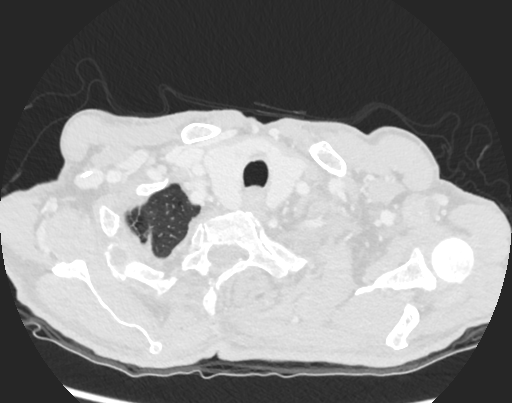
CT of the chest with intravenous contrast, seven axial slices from top to bottom, lung window (level -500, width 1500 HU).
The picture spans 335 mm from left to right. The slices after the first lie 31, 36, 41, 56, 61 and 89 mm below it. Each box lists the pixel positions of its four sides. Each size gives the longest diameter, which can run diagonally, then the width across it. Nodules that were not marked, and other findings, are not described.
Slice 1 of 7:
No nodule is marked on this slice.
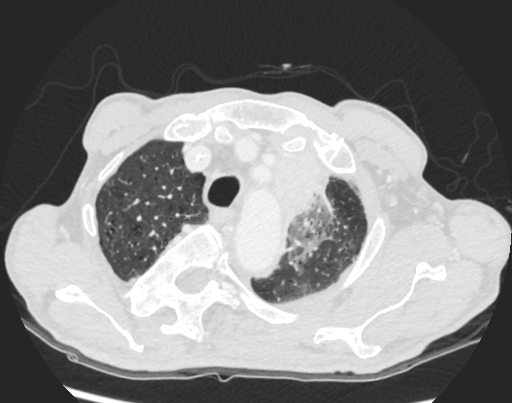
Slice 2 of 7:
Solid mass in the left lung, anteriorly, about 4.9 x 3.1 cm. It lies within left=275, top=153, right=320, bottom=224.
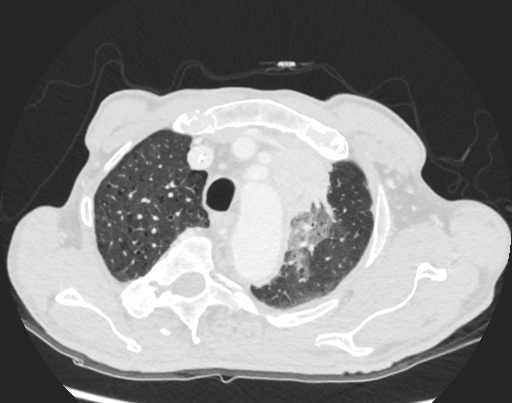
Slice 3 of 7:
About 5.4 x 3.8 cm here. Its bounding box is left=268, top=148, right=331, bottom=214.
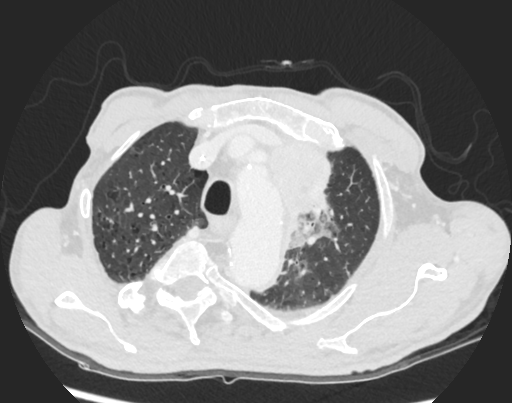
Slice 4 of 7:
The mass measures about 6.0 x 4.4 cm here. Location on the image: left=272, top=145, right=328, bottom=233.
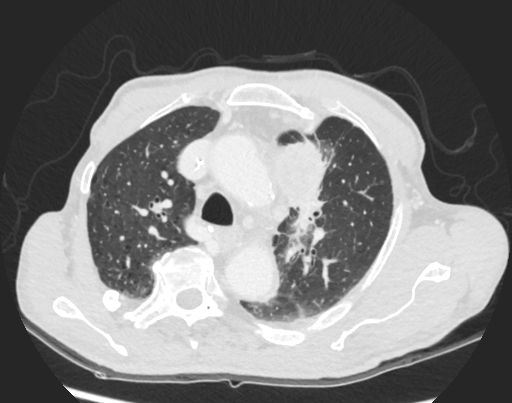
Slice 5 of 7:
About 4.2 x 3.6 cm here. Position: left=272, top=140, right=325, bottom=202.
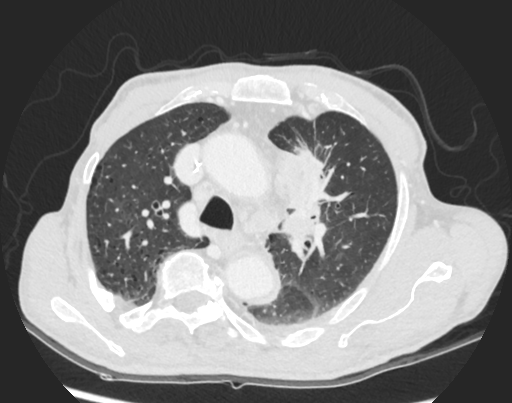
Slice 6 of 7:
The mass measures about 4.1 x 3.5 cm here. Position: left=276, top=150, right=321, bottom=209.
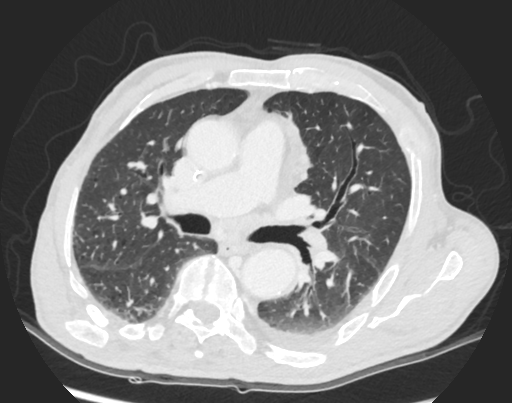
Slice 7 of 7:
No marked nodule on this slice.
IMPRESSION: Solid mass in the left lung. It is 6.0 x 4.4 cm at its widest and spans 44 mm craniocaudally.